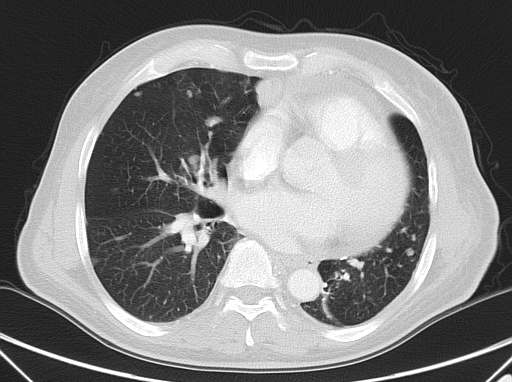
CT of the chest, contrast-enhanced, an overview slice, then enlarged views.
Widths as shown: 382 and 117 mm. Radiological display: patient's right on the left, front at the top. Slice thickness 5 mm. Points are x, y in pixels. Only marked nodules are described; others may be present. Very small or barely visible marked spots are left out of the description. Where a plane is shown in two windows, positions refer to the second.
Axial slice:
Seven nodules are seen on this slice. (1) Pulmonary nodule, 6 x 4 mm, in the right lung, anteriorly, at (137, 94). (2) 6 x 4 mm pulmonary nodule in the right lung, anterior, at (189, 92). (3) 13 x 8 mm solid pulmonary nodule in the right lung, at (194, 159). (4) Pulmonary nodule, 12 x 8 mm, in the right lung, anteriorly, surrounded by aerated lung, at (213, 121). (5) 27 x 19 mm solid lesion, anterior, at (267, 93). (6) 8 mm pulmonary nodule in the left lung, close to the pleura, at (411, 251). (7) 5 mm pulmonary nodule in the lower zone of the left lung, subpleural, at (413, 237).
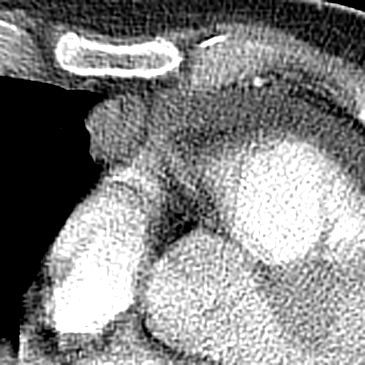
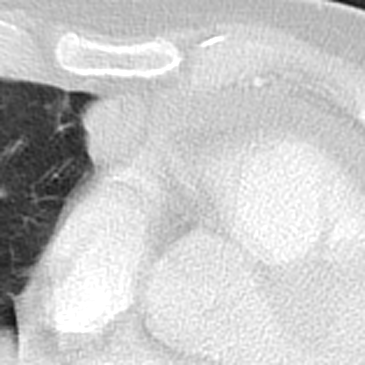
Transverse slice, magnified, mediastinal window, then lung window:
A solid lesion is seen in the lung; it measures about 27 x 19 mm on this slice. It is of soft-tissue attenuation, about 40 HU.
Impression: Multiple pulmonary nodules in both lungs.